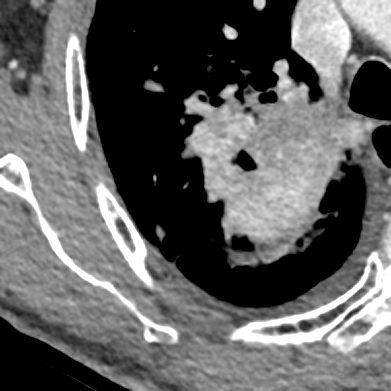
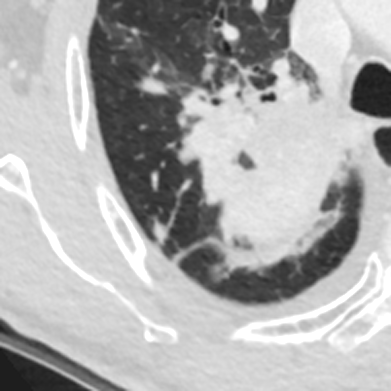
Thoracic CT, one mass in several planes.
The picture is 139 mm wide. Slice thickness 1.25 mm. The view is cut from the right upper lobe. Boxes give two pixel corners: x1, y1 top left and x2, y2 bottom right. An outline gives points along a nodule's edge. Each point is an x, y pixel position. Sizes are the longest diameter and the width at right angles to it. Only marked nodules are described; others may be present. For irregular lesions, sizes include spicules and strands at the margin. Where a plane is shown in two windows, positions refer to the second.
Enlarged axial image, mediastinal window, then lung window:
There are two pulmonary lesions on this slice. (1) Nodule, 9 by 4 mm, in the right lung, in contact with the chest wall pleura, within x1=156 y1=222 x2=166 y2=246. (2) 70 by 61 mm solid mass in the right upper lobe, abutting the mediastinal or hilar structures, within x1=181 y1=89 x2=351 y2=271.
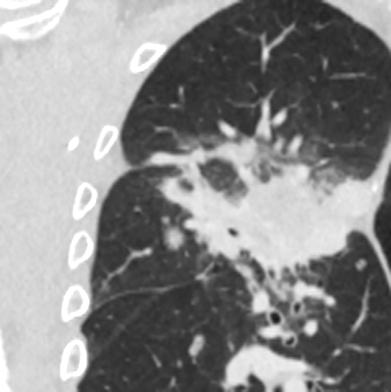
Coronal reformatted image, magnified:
A group of merging nodules or irregular mass is seen in the right upper lobe; it measures about 75 by 41 mm on this plane. Position: x1=150 y1=141 x2=350 y2=264.
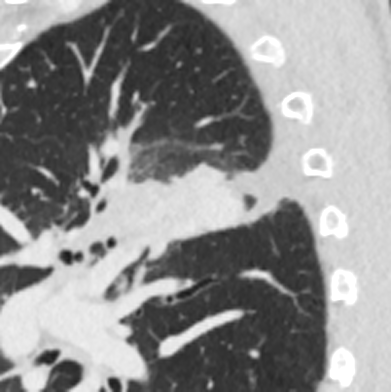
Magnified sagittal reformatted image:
There is an irregular mass or group of merging nodules in the right upper lobe, measuring about 66 by 44 mm. Its edge follows 77,237 121,239 110,260 125,264 147,245 159,256 170,242 260,212 246,211 211,166 135,180 131,146 120,141 111,204.
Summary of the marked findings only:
These slices show multiple lesions in the right lung.